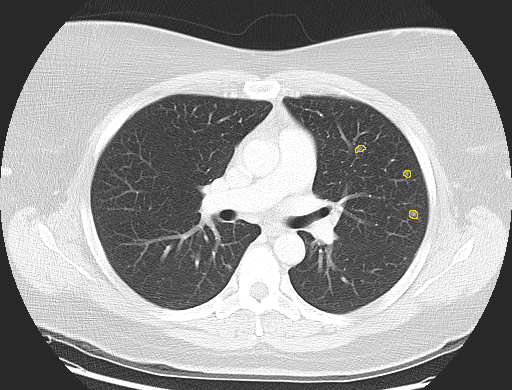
CT of the lungs with intravenous contrast, axial slice, lung window.
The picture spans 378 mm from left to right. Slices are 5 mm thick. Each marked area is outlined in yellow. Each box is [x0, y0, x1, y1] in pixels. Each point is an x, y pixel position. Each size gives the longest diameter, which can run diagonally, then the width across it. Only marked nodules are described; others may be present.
{"findings": "There are three pulmonary nodules on this slice. (1) 6 by 4 mm nodule in the left mid lung, anteriorly, away from the chest wall, within [356, 146, 364, 151]. (2) Nodule, 4 mm, in the left mid lung, subpleural, at (407, 173). (3) 6 mm nodule in the left mid lung, peripheral, within [410, 211, 416, 217].", "impression": "Multiple pulmonary nodules in the left lung, up to 6 mm here."}